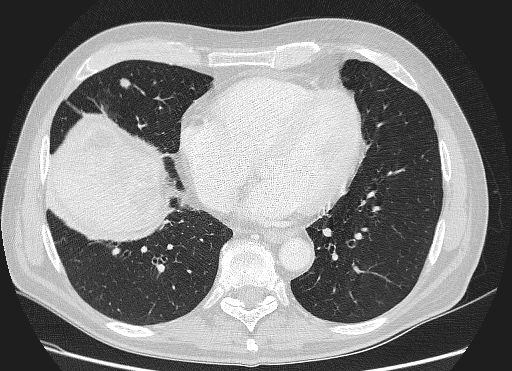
Chest CT with intravenous contrast, transverse slice through the lower lungs, lung window.
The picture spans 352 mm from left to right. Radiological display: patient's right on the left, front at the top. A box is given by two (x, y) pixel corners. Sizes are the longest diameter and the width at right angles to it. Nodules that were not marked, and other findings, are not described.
- Findings: Solid nodule in the right lower lung, anteriorly, about 8 x 6 mm.
- Position: (120, 78)-(129, 87).